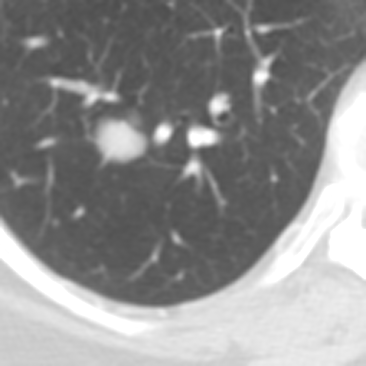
CT of the chest, magnified axial slice, lung window.
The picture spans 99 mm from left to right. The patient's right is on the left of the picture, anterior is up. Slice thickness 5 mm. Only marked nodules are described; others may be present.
Findings: A solid nodule is seen in the lung; it measures about 15 x 12 mm on this slice.